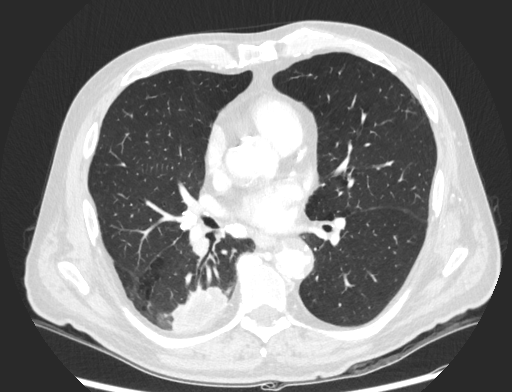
Chest CT with intravenous contrast, whole-chest slice followed by magnified views.
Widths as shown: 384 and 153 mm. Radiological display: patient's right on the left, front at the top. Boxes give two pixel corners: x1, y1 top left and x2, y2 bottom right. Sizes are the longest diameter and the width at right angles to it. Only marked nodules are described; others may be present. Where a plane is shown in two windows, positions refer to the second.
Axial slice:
Solid mass in the right mid zone, posterior, about 48 by 32 mm. Position: x1=171 y1=285 x2=229 y2=333.
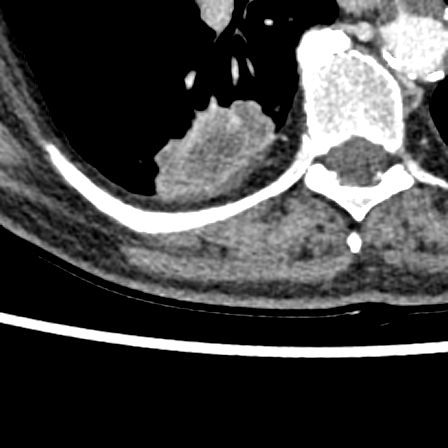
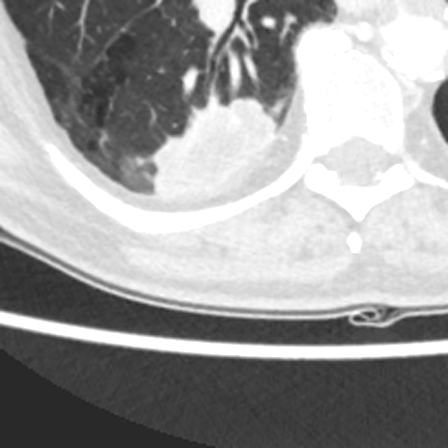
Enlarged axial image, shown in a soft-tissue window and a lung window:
There is a solid mass in the lung, measuring about 48 by 32 mm. On the soft-tissue window it remains visible, about 50 HU. Location on the image: x1=152 y1=94 x2=280 y2=201.
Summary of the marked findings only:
Solid mass in the right mid lung, up to 48 mm on these images.